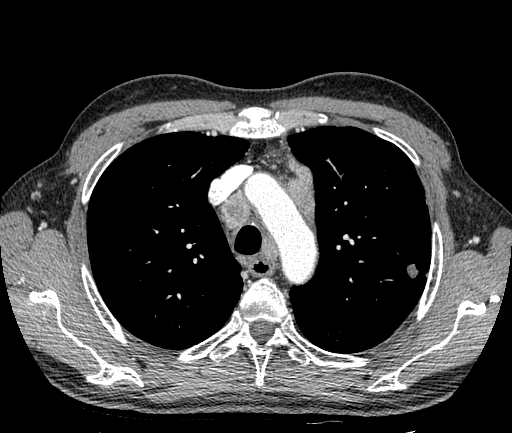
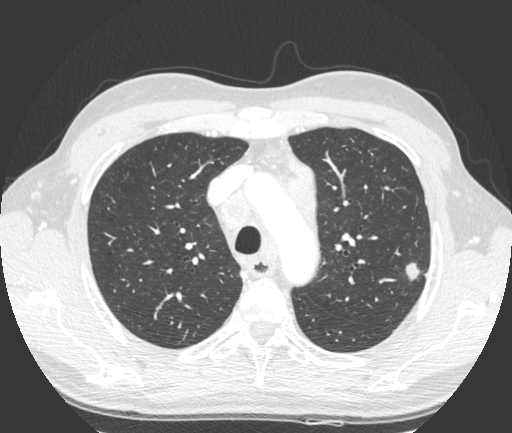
Chest CT, contrast-enhanced, axial slice, mediastinal window, then lung window.
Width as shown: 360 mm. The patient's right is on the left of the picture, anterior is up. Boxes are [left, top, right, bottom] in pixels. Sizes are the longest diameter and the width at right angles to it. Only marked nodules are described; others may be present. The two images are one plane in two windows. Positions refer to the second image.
Description: Solid nodule in the left upper lobe, about 1.4 x 1.1 cm. It is of uniform soft-tissue density and hides the vessels within it. Location on the image: [406, 263, 420, 282].
Conclusion: Solid nodule in the left upper lobe, 1.4 cm.